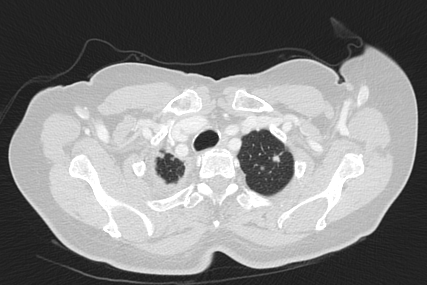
CT of the lungs, contrast-enhanced, six axial slices from top to bottom, lung window (level -450, width 1500 HU).
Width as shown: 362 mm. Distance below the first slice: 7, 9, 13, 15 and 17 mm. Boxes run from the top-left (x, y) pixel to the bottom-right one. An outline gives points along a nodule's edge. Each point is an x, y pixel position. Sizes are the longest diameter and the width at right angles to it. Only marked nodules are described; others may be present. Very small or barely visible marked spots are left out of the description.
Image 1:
Two nodules are seen on this slice. (1) 4 mm nodule in the left upper zone, away from the chest wall, at (262, 168). (2) 6 mm nodule in the upper zone of the left lung, within (274, 156) to (280, 161).
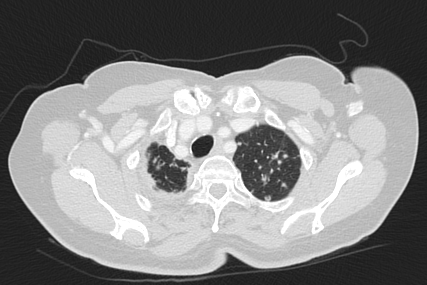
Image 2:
This slice shows at least four nodules. (1) 3 mm nodule in the left upper lung, anteriorly, at (239, 144). (2) Cluster of touching nodules or irregular nodule, 6 x 4 mm, in the upper zone of the left lung, posterior, at (264, 179). (3) Cluster of touching nodules or irregular nodule, 5 mm, in the upper zone of the left lung, posteriorly, at (266, 199). (4) Nodule, 3 mm, in the upper zone of the left lung, posterior, at (284, 185).
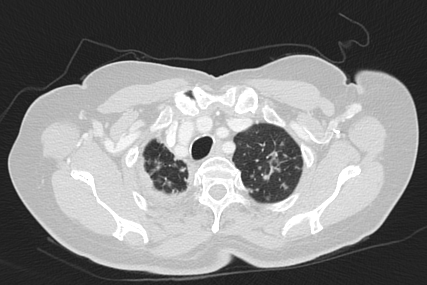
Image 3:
There are two pulmonary nodules on this slice. (1) Nodule, 3 mm, in the left upper zone, posteriorly, at (257, 190). (2) 6 x 3 mm nodule in the left upper zone, posterior, peripheral, at (284, 184).
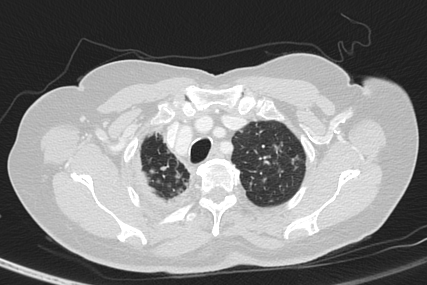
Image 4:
There is a nodule in the upper zone of the left lung, away from the chest wall, measuring about 2 mm. It lies at (269, 156).
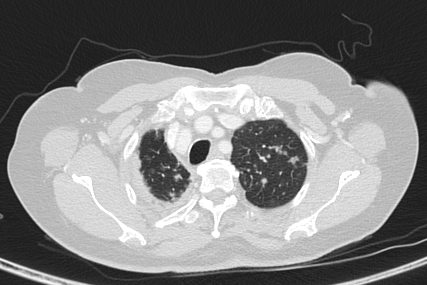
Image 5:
At least three nodules are seen on this slice. (1) Nodule, 6 mm, in the left upper lung, surrounded by aerated lung, within (260, 179) to (267, 184). (2) 2 mm nodule in the left upper lung, surrounded by aerated lung, at (269, 156). (3) 8 x 6 mm irregular nodule or cluster of touching nodules in the left upper lung, outline 299,160 296,156 289,161 291,161 294,164 297,160.
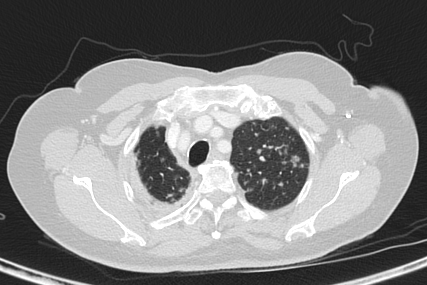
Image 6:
At least five nodules are seen on this slice. (1) 4 x 2 mm nodule in the left upper zone, at (249, 170). (2) Nodule, 6 x 3 mm, in the upper zone of the left lung, posteriorly, within (247, 188) to (253, 191). (3) Nodule, 4 mm, in the upper zone of the left lung, posterior, at (281, 184). (4) Nodule, 2 mm, in the left upper lung, anteriorly, at (286, 127). (5) 10 x 8 mm irregular nodule or cluster of touching nodules in the left upper zone, subpleural, within (291, 155) to (300, 166).
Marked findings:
These slices show multiple nodules in the left lung.